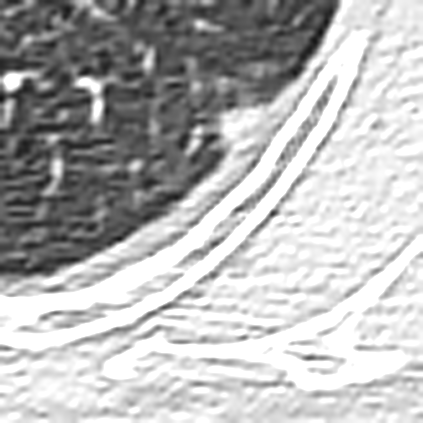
Chest CT, axial image, magnified, lung window.
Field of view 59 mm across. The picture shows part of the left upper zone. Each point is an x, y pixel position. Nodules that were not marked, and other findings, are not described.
There is a nodule in the left upper zone, against the costal pleura, measuring about 0.8 x 0.5 cm. Position: (236, 127).